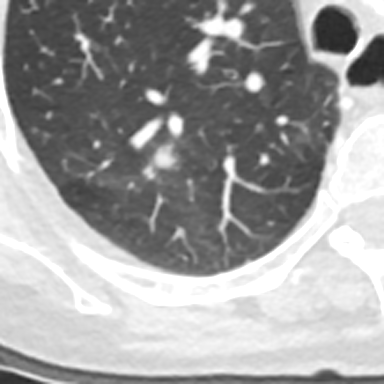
Chest CT, six magnified axial slices from top to bottom, lung window settings.
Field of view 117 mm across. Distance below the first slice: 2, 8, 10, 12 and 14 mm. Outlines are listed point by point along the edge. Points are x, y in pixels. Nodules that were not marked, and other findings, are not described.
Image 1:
This slice shows a solid nodule of about 0.8 x 0.8 cm in the lung. It is larger on the slices below. Outline: 162,146 155,154 155,165 163,170 174,170 179,165 175,149.
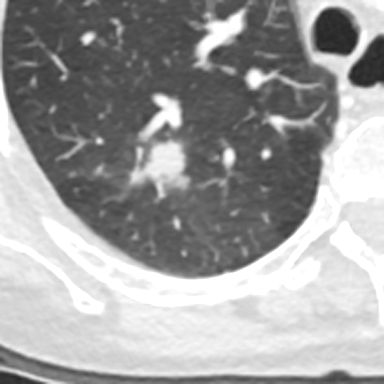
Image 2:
A solid nodule is seen in the lung; it measures about 1.8 x 1.3 cm on this slice. This slice passes near its upper edge. Its outline runs through 182,147 177,143 155,146 150,163 136,172 132,179 136,182 154,179 167,184 181,179 186,170.
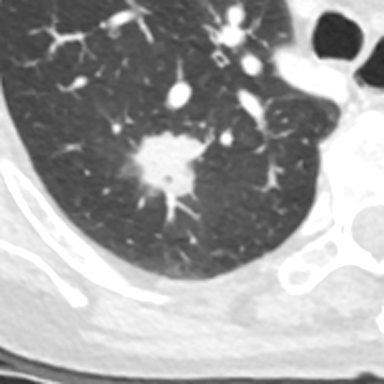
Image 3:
Solid nodule in the lung, surrounded by aerated lung, about 2.3 x 2.2 cm. It is of uniform soft-tissue density and hides the vessels within it. Its outline runs through 146,137 135,160 141,172 141,181 174,198 191,195 196,189 191,165 207,151 207,146 188,134 165,132.
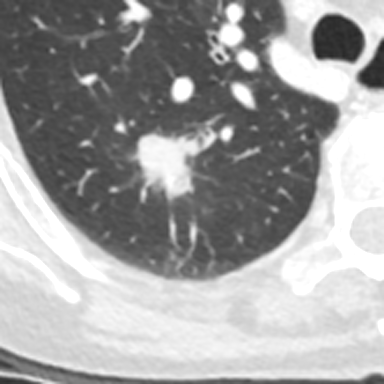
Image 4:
A solid nodule is seen in the lung; it measures about 2.1 x 1.4 cm on this slice. Outline: 146,137 141,142 139,153 146,177 159,180 175,196 188,193 191,190 191,179 184,165 184,149 177,142 171,143 156,136.
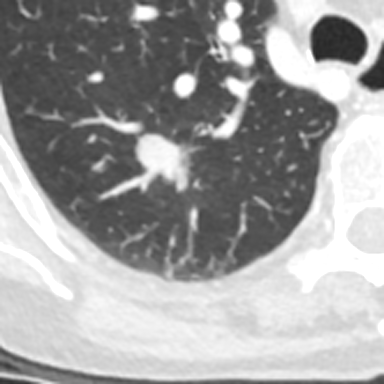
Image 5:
This slice shows a solid nodule of about 1.9 x 1.2 cm in the lung. Outline: 137,141 134,155 150,174 170,182 186,177 182,149 177,144 157,134 145,134.
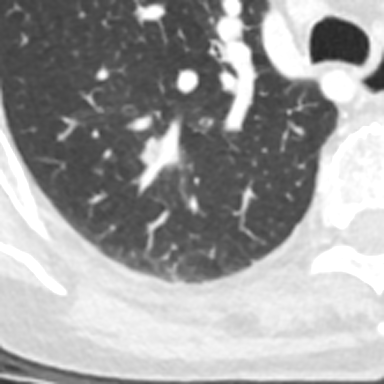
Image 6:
There is a solid nodule in the lung, measuring about 0.9 x 0.5 cm. It is larger on the slices above. Its edge follows 156,137 143,150 141,158 144,163 153,164 159,154 161,140.
Impression: Solid nodule in the lung. It has a volume of about 3 mL and a craniocaudal extent of 16 mm.